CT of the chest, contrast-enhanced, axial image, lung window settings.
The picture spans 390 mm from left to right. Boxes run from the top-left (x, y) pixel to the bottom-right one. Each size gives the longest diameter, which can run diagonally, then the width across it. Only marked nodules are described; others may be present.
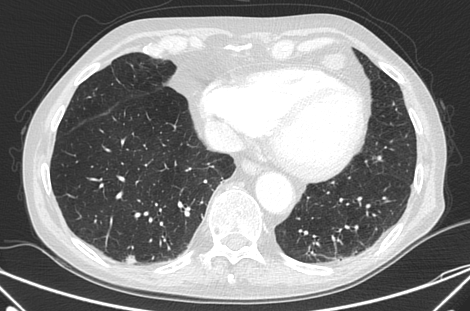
FINDINGS: Solid nodule in the right lower zone, posteriorly, against the costal pleura, about 10 by 9 mm. It is of uniform soft-tissue density and hides the vessels within it. It lies within (126, 255) to (136, 264).